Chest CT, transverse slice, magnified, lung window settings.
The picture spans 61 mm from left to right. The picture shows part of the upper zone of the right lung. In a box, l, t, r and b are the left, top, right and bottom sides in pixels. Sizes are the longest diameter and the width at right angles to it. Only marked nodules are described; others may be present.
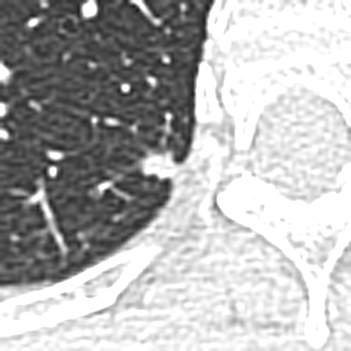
On this image: Solid nodule in the right upper lung, about 6 mm. It lies within l=144, t=152, r=180, b=180.